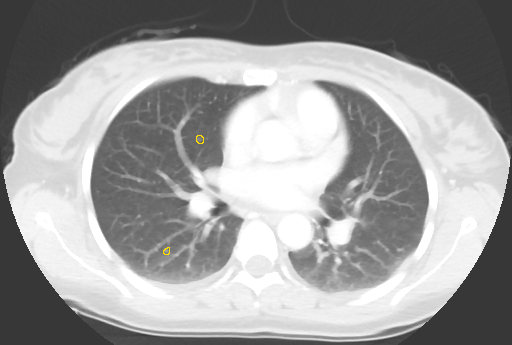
CT of the chest, contrast-enhanced, transverse slice, lung window.
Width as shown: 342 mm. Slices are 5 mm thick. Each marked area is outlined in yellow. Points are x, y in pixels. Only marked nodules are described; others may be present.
- Findings: There are two pulmonary nodules on this slice. (1) Nodule, 0.4 x 0.3 cm, in the right lung, posterior, at (166, 251). (2) Nodule, 0.5 x 0.4 cm, in the right lung, surrounded by aerated lung, at (199, 138).
- Impression: Multiple pulmonary nodules in the right lung, up to 0.5 cm here.